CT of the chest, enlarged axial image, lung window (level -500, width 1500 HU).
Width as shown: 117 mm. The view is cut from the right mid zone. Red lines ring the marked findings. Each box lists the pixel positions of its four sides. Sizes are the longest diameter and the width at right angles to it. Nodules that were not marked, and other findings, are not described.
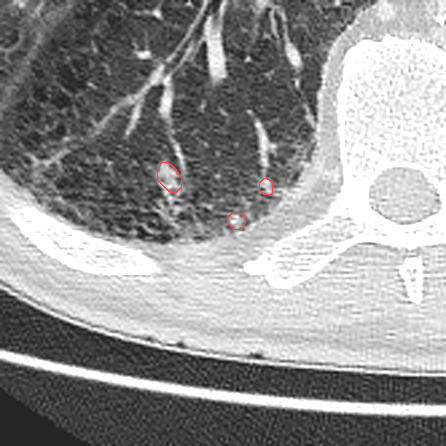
Description: Three nodules are seen on this slice. (1) 8 by 5 mm solid lung nodule in the right mid lung, within left=159, top=164, right=179, bottom=190. (2) Lung nodule, 4 mm, in the right lung, within left=229, top=215, right=243, bottom=227. (3) Lung nodule, 4 mm, in the right lung, within left=261, top=180, right=270, bottom=192.
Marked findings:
Multiple pulmonary nodules, up to 8 mm here.